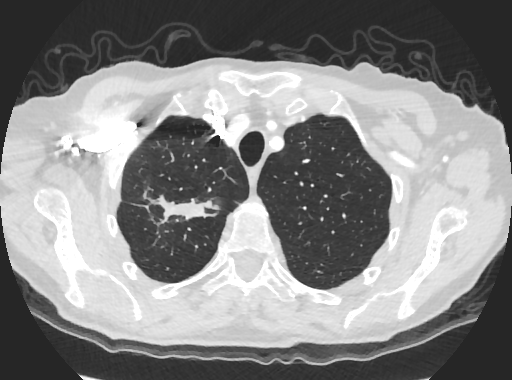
Thoracic CT, axial slice through the upper lungs, lung window.
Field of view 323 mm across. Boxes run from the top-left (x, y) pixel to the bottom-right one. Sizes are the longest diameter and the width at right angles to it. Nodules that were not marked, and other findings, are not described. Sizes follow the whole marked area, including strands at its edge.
FINDINGS: Solid mass in the right upper lobe, about 35 x 22 mm. Location on the image: (158, 196) to (211, 222).